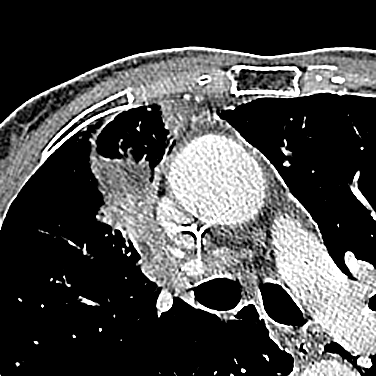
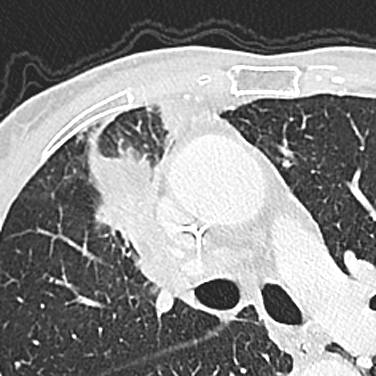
CT of the chest, transverse slice, magnified, mediastinal window, then lung window.
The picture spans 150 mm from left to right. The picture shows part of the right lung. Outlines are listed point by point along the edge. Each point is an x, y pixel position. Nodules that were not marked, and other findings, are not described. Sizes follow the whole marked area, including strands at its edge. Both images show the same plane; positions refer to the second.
A solid lung mass is seen in the right lung; it measures about 7.6 x 3.2 cm in its largest part on this slice. It is cut in two separate parts on this slice. It is of soft-tissue attenuation, about 70 HU. Its edge follows 98,125 89,152 100,194 94,215 121,233 144,277 171,294 184,291 154,216 160,168 131,145 121,158 95,146 127,112.